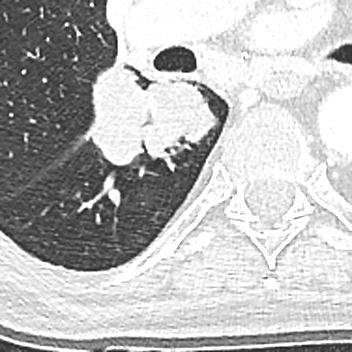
Chest CT, series of five enlarged axial images, cranial to caudal, lung window.
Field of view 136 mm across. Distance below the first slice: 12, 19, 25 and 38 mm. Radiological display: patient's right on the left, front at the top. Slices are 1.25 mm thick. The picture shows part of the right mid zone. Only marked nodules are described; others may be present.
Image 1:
This slice shows a solid lung mass of about 50 x 44 mm in the mid zone of the right lung.
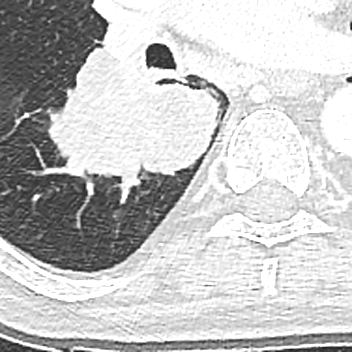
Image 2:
Solid lung mass in the right mid lung, against the mediastinum or hilum, about 67 x 57 mm. It is of uniform soft-tissue density and hides the vessels within it.
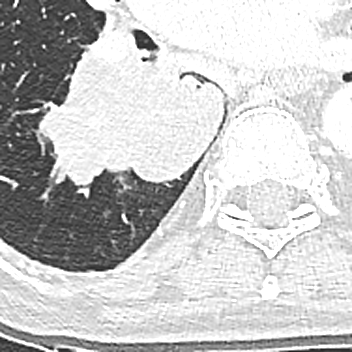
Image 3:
A solid lung mass is seen in the right mid zone, against the mediastinum or hilum; it measures about 72 x 54 mm on this slice.
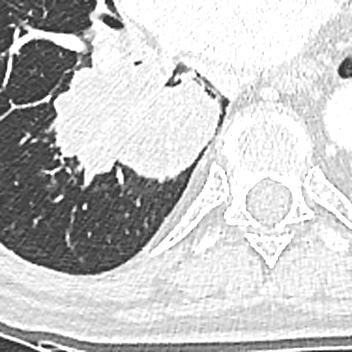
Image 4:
This slice shows a solid lung mass of about 66 x 48 mm in the right mid lung, abutting the mediastinal or hilar structures.
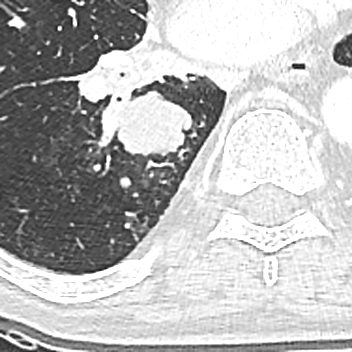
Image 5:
This slice shows a solid lung mass of about 29 x 23 mm in the right mid zone. It is larger on the slices above.
IMPRESSION: Solid lung mass in the right mid lung, up to 72 mm on these images.